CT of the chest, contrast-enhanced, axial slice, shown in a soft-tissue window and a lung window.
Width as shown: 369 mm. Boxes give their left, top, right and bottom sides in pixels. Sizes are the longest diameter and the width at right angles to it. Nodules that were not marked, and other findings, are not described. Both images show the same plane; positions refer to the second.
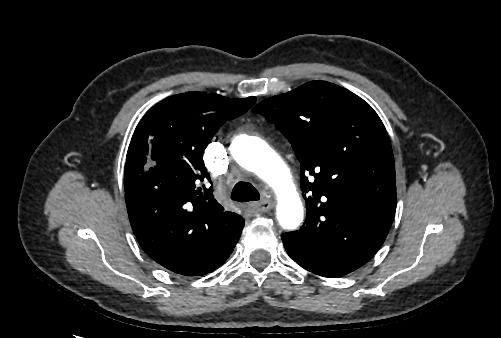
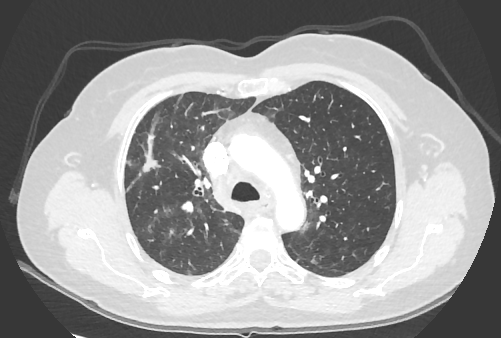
On this image: Solid lesion in the upper zone of the right lung, about 11 x 7 mm. It is dense throughout, with no ground-glass part. Position: left=144, top=161, right=156, bottom=171.
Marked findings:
11 mm solid lesion in the right upper zone.